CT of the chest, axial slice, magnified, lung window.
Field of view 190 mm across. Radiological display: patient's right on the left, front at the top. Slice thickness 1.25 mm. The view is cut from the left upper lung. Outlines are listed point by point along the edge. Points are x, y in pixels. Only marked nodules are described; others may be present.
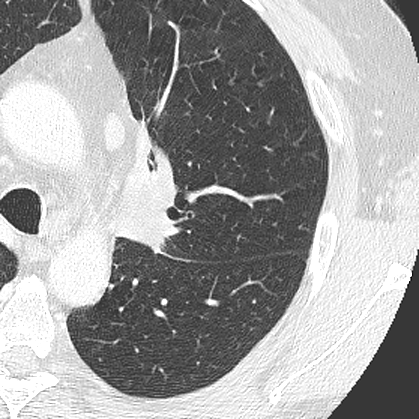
Findings: Solid mass in the upper zone of the left lung, about 57 x 32 mm. Its outline runs through 141,125 137,156 117,211 116,235 161,248 176,230 169,220 176,194 176,168 166,155 156,152 155,172 150,174 145,169 149,129.